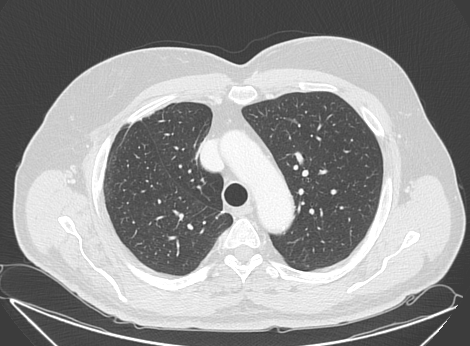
Chest CT, four axial slices from top to bottom, lung window (level -600, width 1600 HU).
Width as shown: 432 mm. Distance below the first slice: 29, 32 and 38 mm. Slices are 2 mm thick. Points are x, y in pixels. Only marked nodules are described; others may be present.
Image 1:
No nodule is marked on this slice.
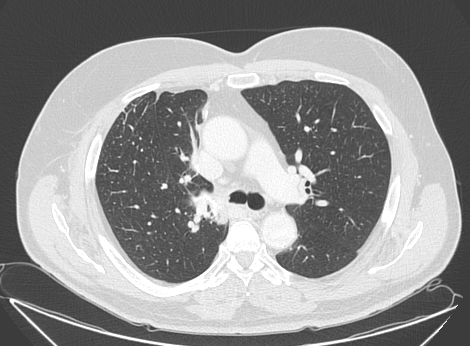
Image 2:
There is a solid lung mass in the mid zone of the right lung, measuring about 18 x 12 mm. This slice passes near its upper edge. Location on the image: (223, 211).
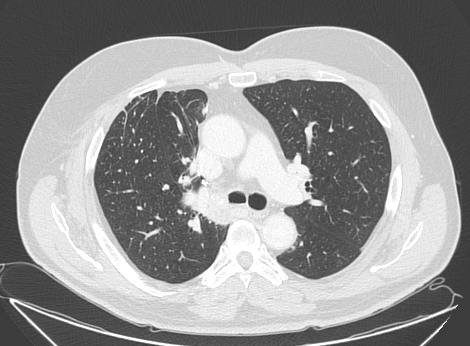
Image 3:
About 24 x 22 mm here. It is of uniform soft-tissue density and hides the vessels within it. Location on the image: (219, 213).
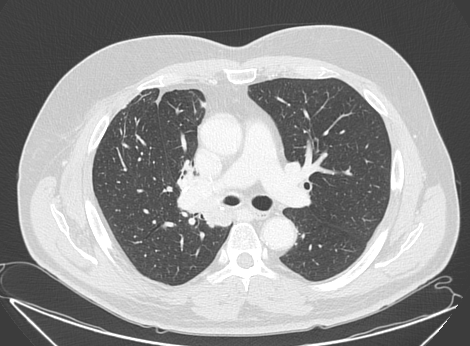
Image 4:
At this level it is about 26 x 21 mm. It lies at (213, 216).
Impression: Solid lung mass in the mid zone of the right lung, up to 26 mm on these images.